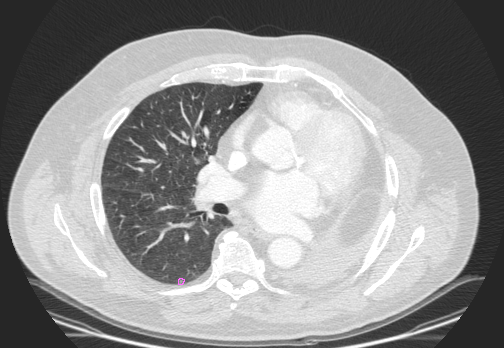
CT of the chest, contrast-enhanced, axial slice, lung window (level -500, width 1500 HU).
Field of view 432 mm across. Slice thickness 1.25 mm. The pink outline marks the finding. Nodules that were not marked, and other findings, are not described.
Findings: There is a nodule in the lung, posterior, abutting the pleura, measuring about 0.5 x 0.4 cm.
Conclusion: Nodule in the lung, 0.5 cm.